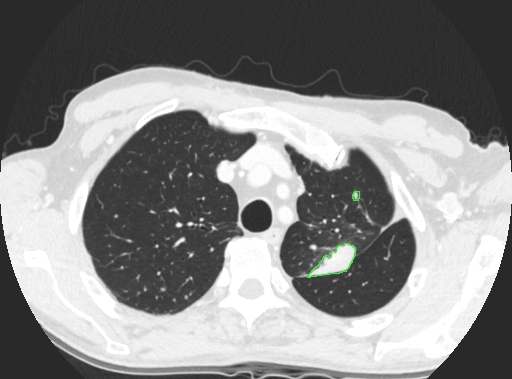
Thoracic CT, axial slice, lung window settings.
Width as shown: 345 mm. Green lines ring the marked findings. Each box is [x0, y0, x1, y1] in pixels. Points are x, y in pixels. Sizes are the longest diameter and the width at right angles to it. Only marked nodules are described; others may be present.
- Findings: There are two pulmonary lesions on this slice. (1) Solid lung mass, 3.7 x 1.6 cm, in the left upper lobe, within [308, 244, 354, 276]. (2) 0.6 x 0.4 cm nodule in the left upper zone, away from the chest wall, at (356, 195).
- Impression: Two pulmonary lesions in the left lung, the largest 3.7 cm on this slice.